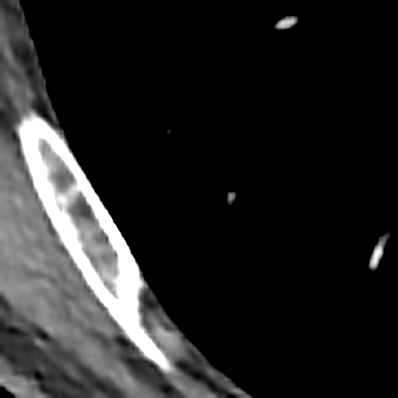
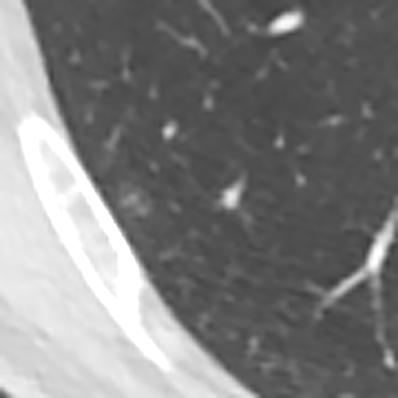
CT of the chest, multiplanar views of a pulmonary nodule.
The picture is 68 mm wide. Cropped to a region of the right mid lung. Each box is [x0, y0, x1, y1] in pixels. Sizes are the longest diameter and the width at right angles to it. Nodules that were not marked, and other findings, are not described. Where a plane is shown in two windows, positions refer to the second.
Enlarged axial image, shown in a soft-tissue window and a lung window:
There is a ground-glass pulmonary nodule in the mid zone of the right lung, measuring about 7 by 5 mm. It disappears on the mediastinal window. It lies within [120, 183, 154, 216].
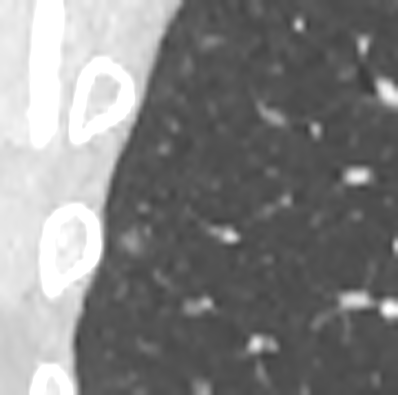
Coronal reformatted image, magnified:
A pure ground-glass pulmonary nodule is seen in the mid zone of the right lung; it measures about 5 mm on this plane. Position: [123, 234, 151, 255].
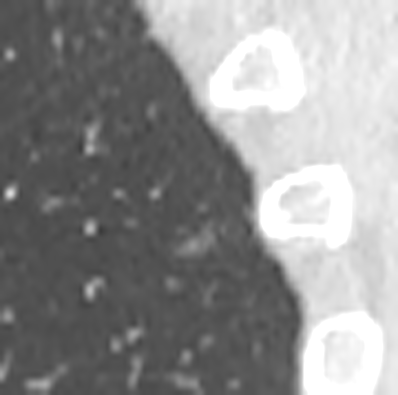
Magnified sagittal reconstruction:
This plane shows a ground-glass pulmonary nodule of about 6 mm in the right mid zone. Location on the image: [180, 234, 215, 255].
IMPRESSION: Ground-glass pulmonary nodule in the right mid zone. It has a volume of about 87 mm³ and a craniocaudal extent of 4 mm.